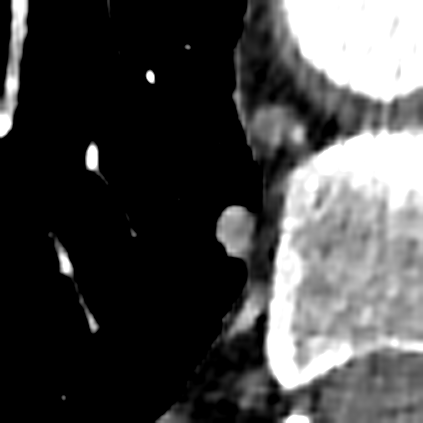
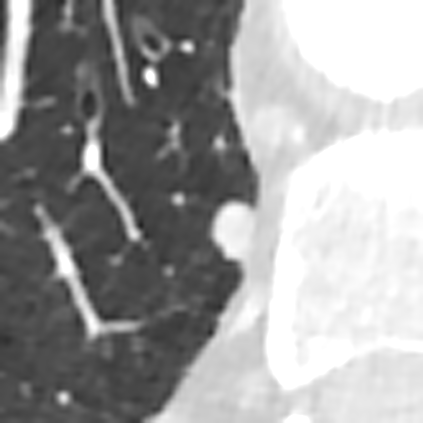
Chest CT, axial image, magnified, shown in a soft-tissue window and a lung window.
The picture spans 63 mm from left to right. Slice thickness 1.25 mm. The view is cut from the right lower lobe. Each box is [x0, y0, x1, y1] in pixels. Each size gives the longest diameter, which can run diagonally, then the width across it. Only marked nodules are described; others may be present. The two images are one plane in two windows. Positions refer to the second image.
{"findings": "Solid nodule in the right lower lobe, about 9 by 7 mm.", "position": "It lies within [214, 204, 259, 264].", "impression": "Right lower lobe: solid nodule, 9 mm."}